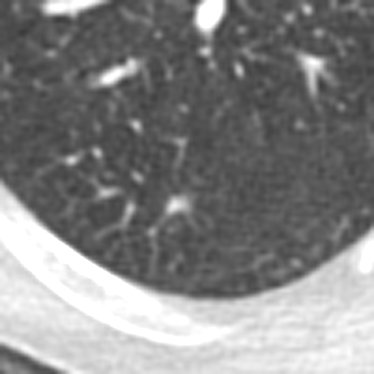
CT of the lungs, enlarged transverse slice, lung window settings.
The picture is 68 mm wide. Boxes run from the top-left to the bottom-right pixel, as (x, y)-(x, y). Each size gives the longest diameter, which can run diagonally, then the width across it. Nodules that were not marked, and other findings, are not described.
FINDINGS: Nodule in the lung, about 0.5 x 0.3 cm. Position: (168, 198)-(190, 216).